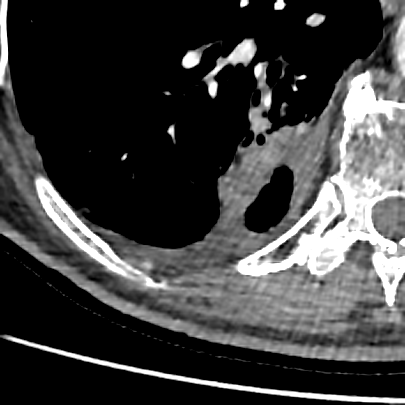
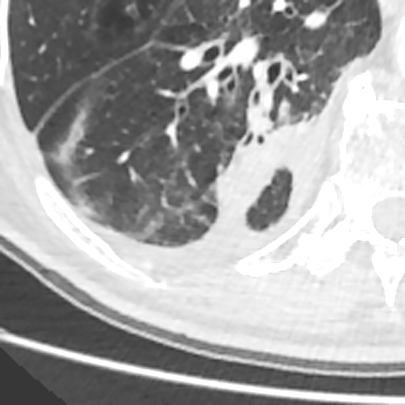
CT of the chest, magnified axial slice, shown in a soft-tissue window and a lung window.
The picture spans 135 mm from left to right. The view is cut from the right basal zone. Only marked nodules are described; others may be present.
On this image: This slice shows a solid lung mass of about 7.4 x 2.8 cm in the basal zone of the right lung.
IMPRESSION: Solid lung mass in the right basal lung, 7.4 cm. A lung mass over 3 cm is treated as cancer until proven otherwise and usually needs PET/CT and tissue sampling.